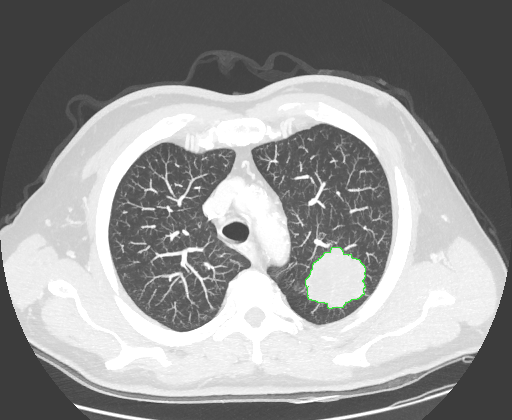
CT of the chest, 8 mm axial MIP, lung window.
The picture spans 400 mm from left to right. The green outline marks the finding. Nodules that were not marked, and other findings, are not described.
Findings: This projection shows a solid mass of about 4.9 x 4.4 cm in the upper zone of the left lung, posterior.
Conclusion: 4.9 cm solid mass in the left upper zone.